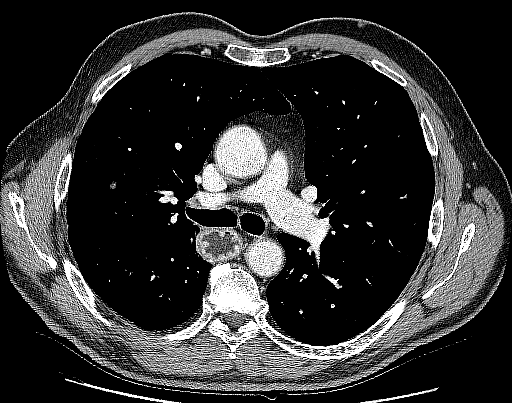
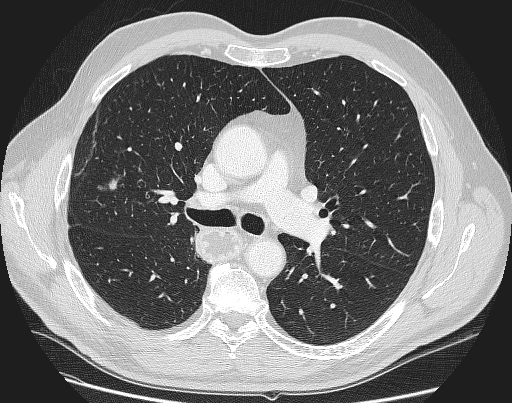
Thoracic CT, axial slice, shown in a soft-tissue window and a lung window.
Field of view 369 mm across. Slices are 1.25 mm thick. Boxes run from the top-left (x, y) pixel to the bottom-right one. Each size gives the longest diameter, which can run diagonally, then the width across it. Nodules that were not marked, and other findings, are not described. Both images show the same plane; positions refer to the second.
Description: A part-solid nodule is seen in the right lung, away from the chest wall; it measures about 13 x 7 mm on this slice. Its solid component is about 7 mm across. On the soft-tissue window only the solid part remains visible. Its bounding box is (108, 175) to (121, 190).
IMPRESSION: Part-solid nodule in the right lung, 13 mm.